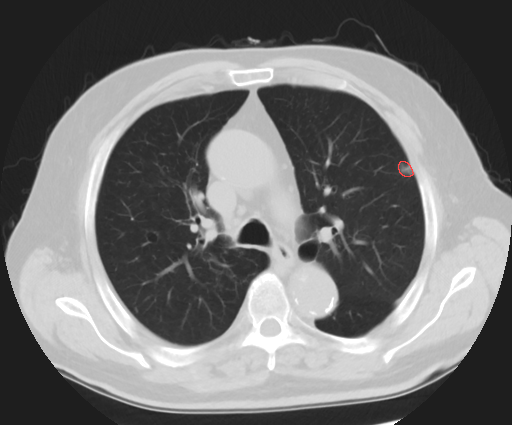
CT of the chest, axial image, lung window settings.
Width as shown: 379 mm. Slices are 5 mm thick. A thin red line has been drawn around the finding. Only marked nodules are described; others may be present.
On this image: This slice shows a pulmonary nodule of about 12 x 8 mm in the left lung.